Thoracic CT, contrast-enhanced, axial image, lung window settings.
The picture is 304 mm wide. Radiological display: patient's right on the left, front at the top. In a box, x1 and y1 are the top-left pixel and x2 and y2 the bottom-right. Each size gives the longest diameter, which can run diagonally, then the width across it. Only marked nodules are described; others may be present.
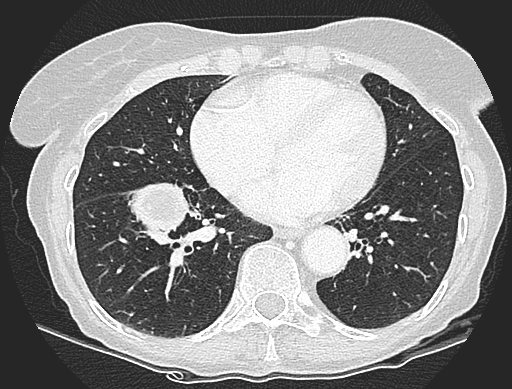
A solid mass is seen in the right lower lung; it measures about 36 by 31 mm on this slice. It is larger on the slices below. Its bounding box is x1=129 y1=184 x2=187 y2=232.